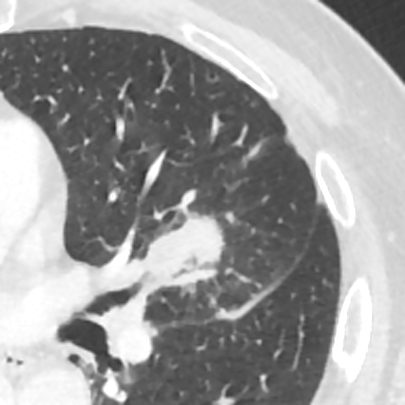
CT of the lungs, series of seven magnified axial images, cranial to caudal, lung window settings.
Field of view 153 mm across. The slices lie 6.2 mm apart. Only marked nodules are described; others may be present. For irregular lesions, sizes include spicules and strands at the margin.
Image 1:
There is a solid mass in the lung, measuring about 37 by 24 mm. It is larger on the slices below.
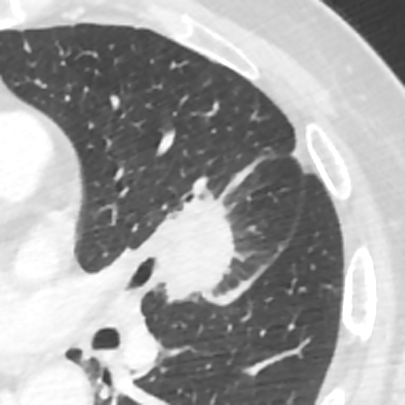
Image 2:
This slice shows a solid mass of about 45 by 35 mm in the lung.
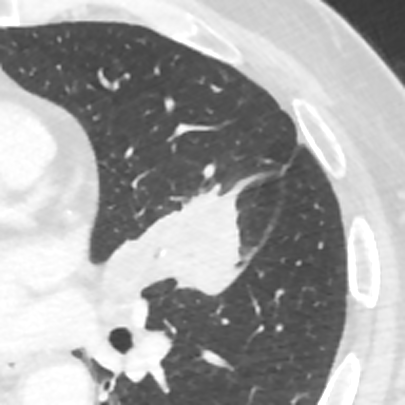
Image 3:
This slice shows a group of merging nodules or irregular mass of about 56 by 35 mm in the lung.
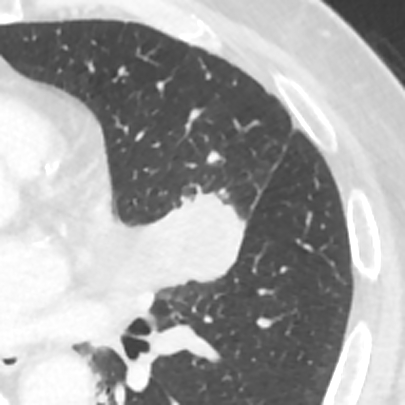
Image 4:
A solid mass is seen in the lung; it measures about 56 by 33 mm on this slice. It is dense throughout, with no ground-glass part.
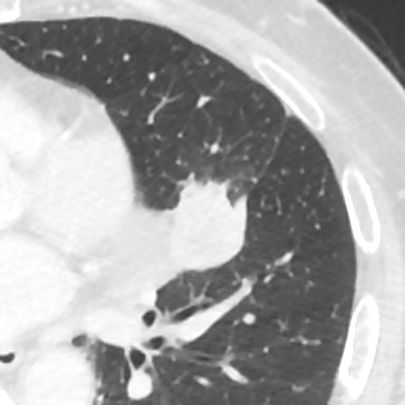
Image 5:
Solid mass in the lung, about 39 by 31 mm.
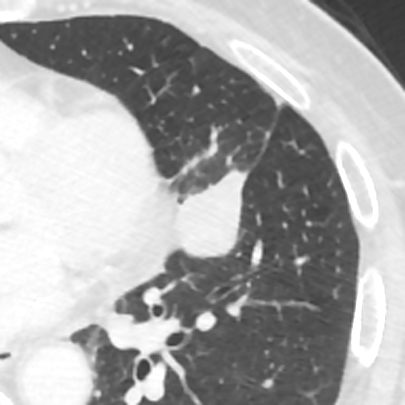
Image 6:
A solid mass is seen in the lung; it measures about 38 by 25 mm on this slice. It is larger on the slices above.
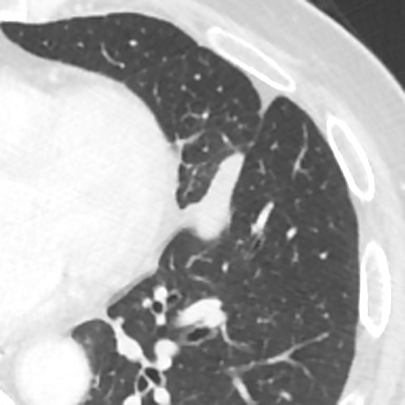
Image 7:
A solid mass is seen in the lung; it measures about 37 by 17 mm on this slice. It is larger on the slices above.
Summary: Solid mass in the lung, up to 56 mm on these images.